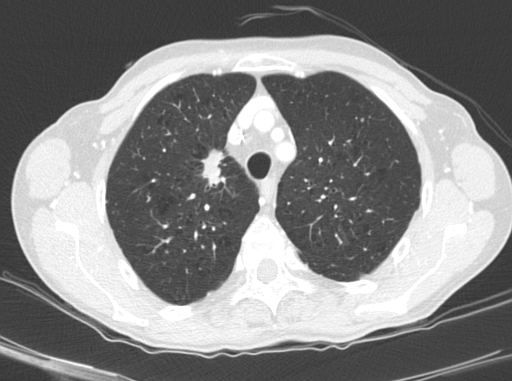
Thoracic CT, contrast-enhanced, axial slice through the upper lungs, lung window settings.
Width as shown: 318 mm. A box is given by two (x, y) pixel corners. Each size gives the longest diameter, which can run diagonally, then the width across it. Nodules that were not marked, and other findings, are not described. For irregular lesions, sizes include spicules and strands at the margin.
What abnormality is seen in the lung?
Irregular solid nodule in the upper zone of the right lung, about 21 x 17 mm.
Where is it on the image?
Location on the image: (203, 152)-(224, 184).